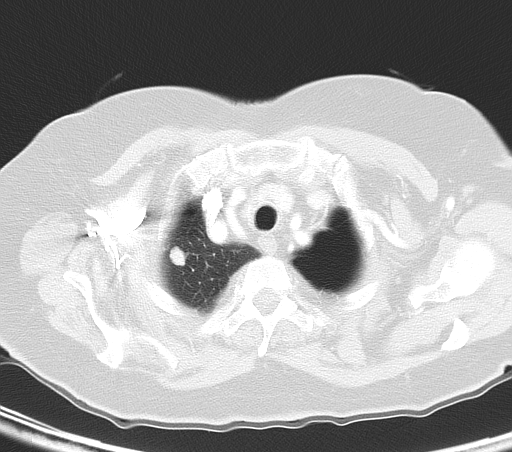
Thoracic CT, seven axial slices from top to bottom, lung window settings.
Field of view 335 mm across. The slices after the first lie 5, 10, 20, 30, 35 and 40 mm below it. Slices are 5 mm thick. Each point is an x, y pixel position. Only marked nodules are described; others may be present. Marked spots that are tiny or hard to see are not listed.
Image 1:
This slice shows a solid nodule of about 15 by 11 mm in the right upper lobe, subpleural. It is dense throughout, with no ground-glass part. It lies about 3 mm from the chest wall pleura. Location on the image: (178, 256).
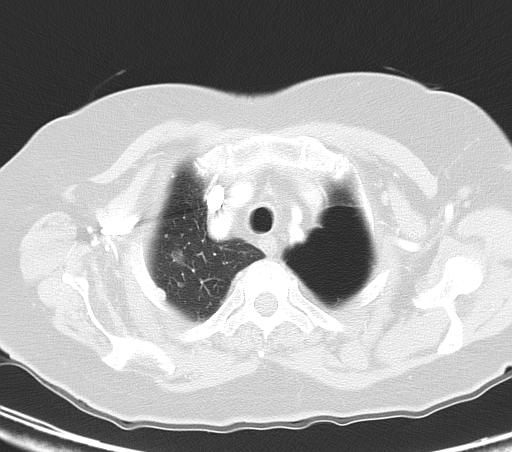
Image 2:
There are four pulmonary nodules on this slice. (1) 9 by 4 mm nodule in the right upper lung, posteriorly, at (161, 291). (2) Nodule, 3 mm, in the right upper lung, subpleural, at (166, 235). (3) Solid nodule, 10 by 7 mm, in the right upper lobe, at (178, 255). (4) Nodule, 5 mm, in the right upper lung, posterior, at (180, 284).
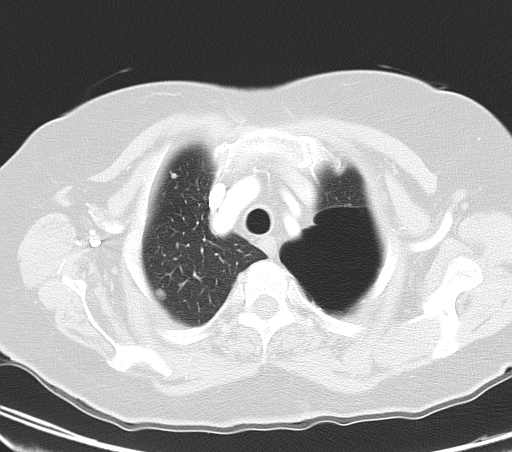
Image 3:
This slice shows two pulmonary nodules. (1) Nodule, 9 by 6 mm, in the upper zone of the right lung, posterior, against the costal pleura, at (160, 293). (2) Nodule, 4 mm, in the right upper lung, anterior, peripheral, at (174, 175).
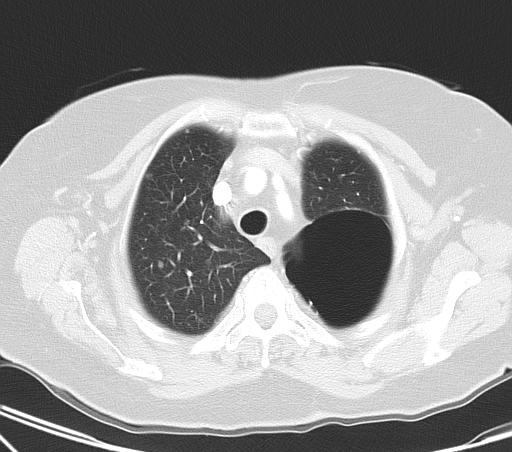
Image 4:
This slice shows two pulmonary nodules. (1) Nodule, 4 mm, in the right upper lung, away from the chest wall, at (161, 265). (2) 3 mm nodule in the right upper lung, anteriorly, abutting the pleura, at (187, 130).
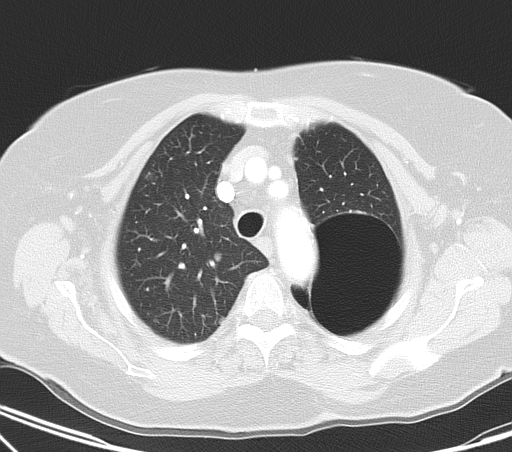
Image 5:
A nodule is seen in the upper zone of the right lung; it measures about 6 mm on this slice. Location on the image: (218, 257).
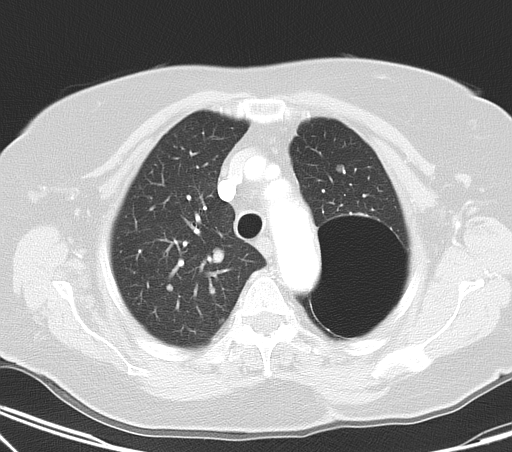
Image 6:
Four nodules are seen on this slice. (1) Nodule, 6 mm, in the right upper lung, posteriorly, away from the chest wall, at (169, 287). (2) Nodule, 5 mm, in the right upper lung, posterior, away from the chest wall, at (212, 291). (3) Nodule, 12 by 9 mm, in the upper zone of the right lung, away from the chest wall, at (218, 253). (4) Nodule, 6 mm, in the upper zone of the left lung, anteriorly, away from the chest wall, at (340, 169).
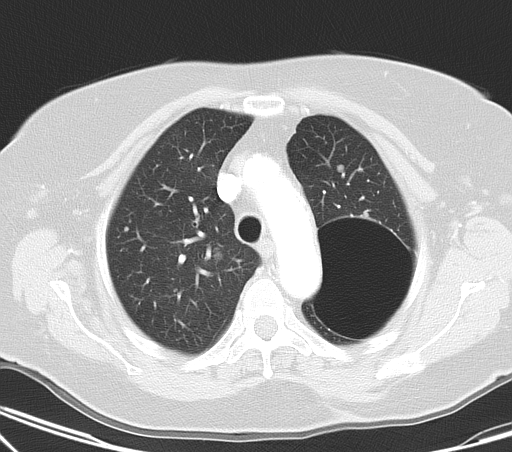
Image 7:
This slice shows at least three nodules. (1) 4 mm nodule in the right upper lung, at (127, 228). (2) 7 mm nodule in the upper zone of the left lung, anterior, away from the chest wall, at (341, 168). (3) Nodule, 5 mm, in the upper zone of the left lung, away from the chest wall, at (365, 214).
IMPRESSION: Multiple pulmonary nodules in both lungs.